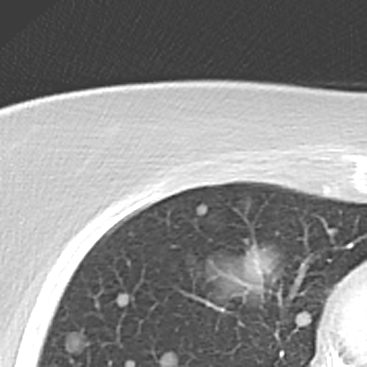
CT of the chest, enlarged axial slice, lung window.
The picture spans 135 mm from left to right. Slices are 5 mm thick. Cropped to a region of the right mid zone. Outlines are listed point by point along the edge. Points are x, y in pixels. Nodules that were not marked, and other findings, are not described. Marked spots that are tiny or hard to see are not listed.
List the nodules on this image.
At least four nodules are seen on this slice. (1) 10 by 8 mm lung nodule in the right lung, peripheral, outline 69,332 64,339 64,344 73,351 84,353 86,337 77,332. (2) 6 mm lung nodule in the right lung, away from the chest wall, outline 129,296 116,297 114,305 117,308 127,306 130,302. (3) 30 by 22 mm solid lung nodule in the mid zone of the right lung, outline 281,254 275,247 266,243 257,243 241,251 218,251 206,261 203,274 205,280 224,295 240,302 255,302 263,298 273,286 281,264. (4) 6 mm lung nodule in the right lung, outline 300,315 295,326 300,331 307,331 311,319.